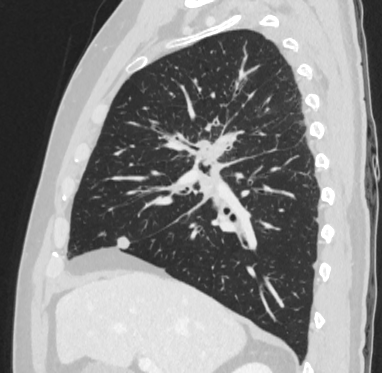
Chest CT with intravenous contrast, sagittal reconstruction, lung window.
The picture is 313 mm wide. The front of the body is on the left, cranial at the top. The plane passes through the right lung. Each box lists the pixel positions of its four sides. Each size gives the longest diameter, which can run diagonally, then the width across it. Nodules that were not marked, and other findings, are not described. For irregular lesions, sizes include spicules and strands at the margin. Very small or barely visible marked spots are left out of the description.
Description: At least two lesions are seen on this plane. (1) Solid nodule, 10 by 9 mm, in the lower zone of the right lung, anteriorly, within left=118, top=238, right=128, bottom=249. (2) 37 by 19 mm solid mass in the right lung, within left=190, top=137, right=233, bottom=163.
Impression: Multiple pulmonary lesions, up to 37 mm here.